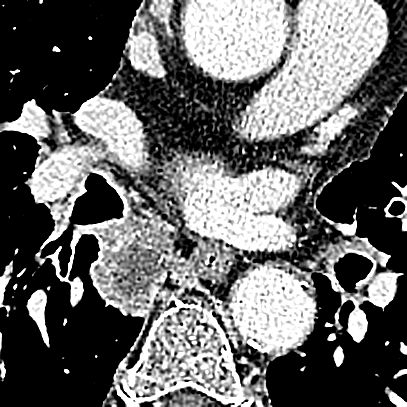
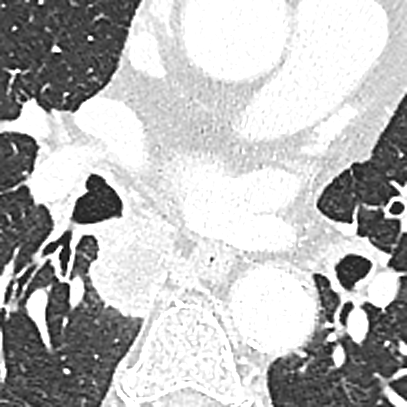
Chest CT, targeted transverse slice, shown in a soft-tissue window and a lung window.
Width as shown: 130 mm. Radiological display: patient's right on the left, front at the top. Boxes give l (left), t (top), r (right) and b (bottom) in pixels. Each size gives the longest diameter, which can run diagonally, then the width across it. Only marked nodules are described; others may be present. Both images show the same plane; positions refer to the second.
A solid mass is seen in the lung, against the mediastinum or hilum; it measures about 3.2 x 2.6 cm on this slice. It is of uniform soft-tissue density and hides the vessels within it. It is of soft-tissue attenuation, about 90 HU. Location on the image: l=88, t=222, r=173, b=320.